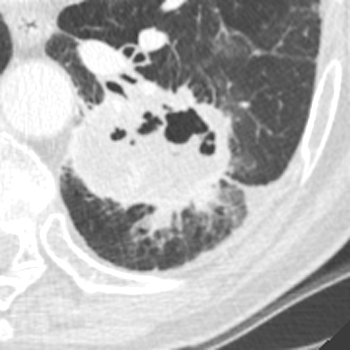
CT of the chest, axial slice, magnified, lung window.
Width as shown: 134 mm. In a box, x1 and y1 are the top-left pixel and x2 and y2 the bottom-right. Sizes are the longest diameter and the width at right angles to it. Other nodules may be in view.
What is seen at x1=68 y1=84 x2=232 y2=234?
Cavitating mass, about 64 by 57 mm. There is cavitation within it.